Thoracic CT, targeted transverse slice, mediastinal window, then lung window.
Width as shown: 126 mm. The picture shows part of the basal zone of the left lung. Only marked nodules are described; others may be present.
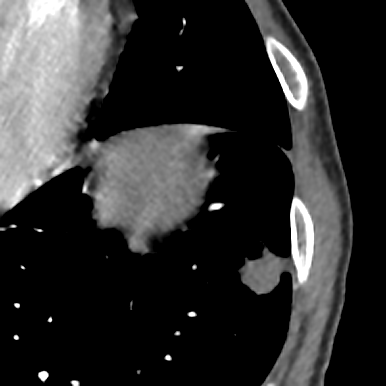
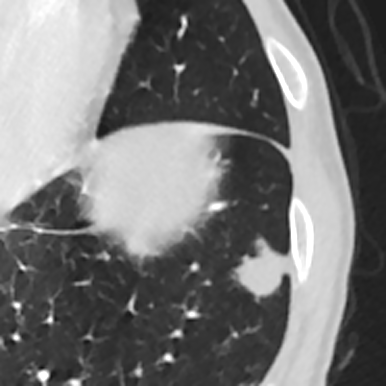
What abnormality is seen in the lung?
There is a solid nodule in the left basal lung, in contact with the chest wall pleura, measuring about 21 x 20 mm.
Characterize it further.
It is dense throughout, with no ground-glass part.